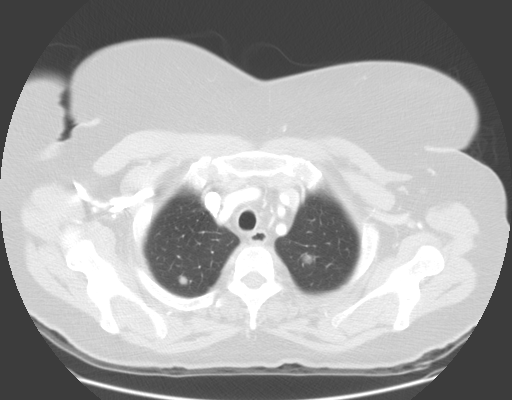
CT of the chest, series of six axial images, cranial to caudal, lung window.
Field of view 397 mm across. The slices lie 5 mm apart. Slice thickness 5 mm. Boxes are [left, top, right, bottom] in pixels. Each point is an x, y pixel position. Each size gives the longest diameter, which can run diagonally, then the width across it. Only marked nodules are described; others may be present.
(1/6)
There are two pulmonary nodules on this slice. (1) 0.8 x 0.6 cm nodule in the apical zone of the right lung, posteriorly, subpleural, within [179, 276, 187, 284]. (2) 0.8 x 0.7 cm nodule in the left apical zone, surrounded by aerated lung, within [302, 255, 312, 264].
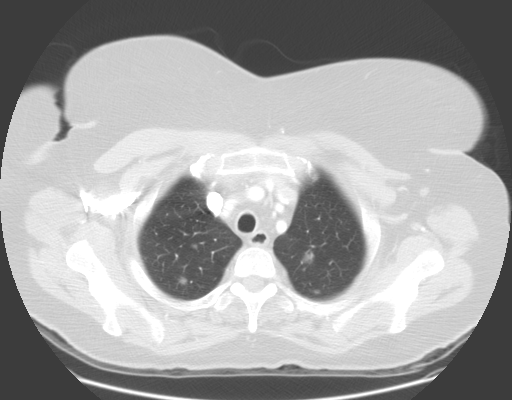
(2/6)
This slice shows four pulmonary nodules. (1) Nodule, 0.7 x 0.6 cm, in the right apical zone, posterior, subpleural, within [180, 277, 186, 285]. (2) Nodule, 0.4 x 0.3 cm, in the right apical lung, away from the chest wall, at (195, 246). (3) Nodule, 1.1 x 0.7 cm, in the left apical zone, away from the chest wall, within [301, 254, 312, 263]. (4) Nodule, 0.6 x 0.4 cm, in the left apical lung, posteriorly, peripheral, within [314, 289, 320, 293].
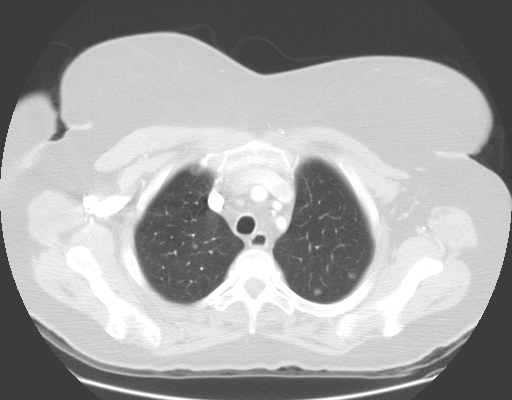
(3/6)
This slice shows two pulmonary nodules. (1) Nodule, 0.5 x 0.4 cm, in the left apical lung, posteriorly, peripheral, within [315, 289, 321, 294]. (2) Nodule, 0.6 x 0.6 cm, in the apical zone of the left lung, posteriorly, peripheral, within [349, 273, 356, 279].
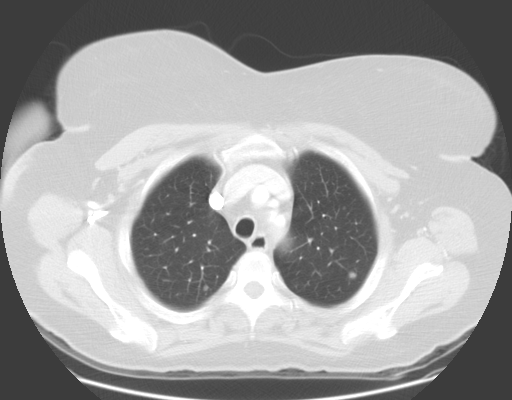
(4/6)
There are two pulmonary nodules on this slice. (1) 0.6 x 0.5 cm nodule in the right apical zone, posterior, at (205, 288). (2) 0.8 x 0.6 cm nodule in the left apical lung, posterior, subpleural, within [348, 271, 357, 279].
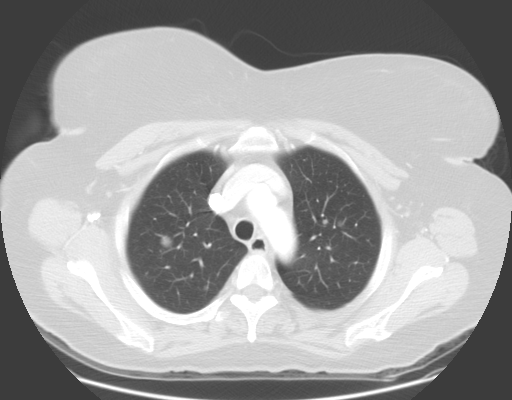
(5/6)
Two nodules are seen on this slice. (1) Nodule, 0.9 x 0.9 cm, in the upper zone of the right lung, surrounded by aerated lung, within [161, 236, 171, 247]. (2) 0.6 x 0.4 cm nodule in the upper zone of the left lung, away from the chest wall, within [322, 220, 328, 224].
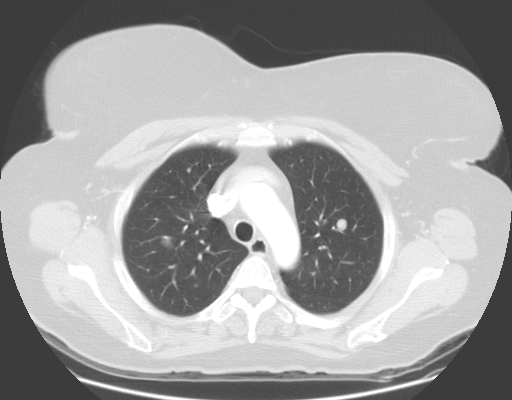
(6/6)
This slice shows two pulmonary nodules. (1) 0.8 x 0.7 cm nodule in the right upper zone, away from the chest wall, within [162, 239, 171, 247]. (2) 0.8 x 0.7 cm nodule in the upper zone of the left lung, surrounded by aerated lung, within [338, 220, 346, 230].
Summary: These slices show multiple nodules in both lungs.